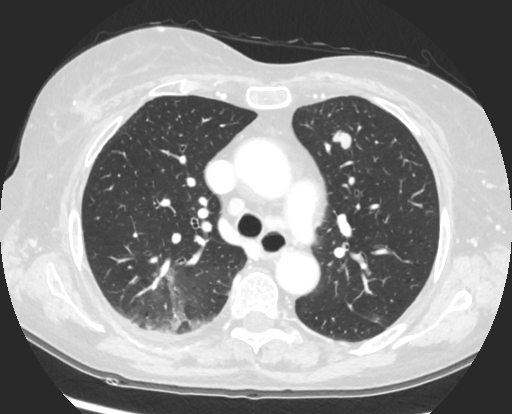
CT of the lungs with intravenous contrast, transverse slice through the upper lungs, lung window settings.
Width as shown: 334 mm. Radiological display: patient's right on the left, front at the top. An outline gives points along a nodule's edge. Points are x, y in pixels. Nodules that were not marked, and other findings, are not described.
Description: This slice shows a solid nodule of about 1.2 x 0.9 cm in the left upper lobe, anterior, away from the chest wall. It is of uniform soft-tissue density and hides the vessels within it. Outline: 338,133 335,136 334,141 339,142 344,148 347,148 351,142 349,135.
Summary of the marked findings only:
Solid nodule in the left upper lobe, 1.2 cm.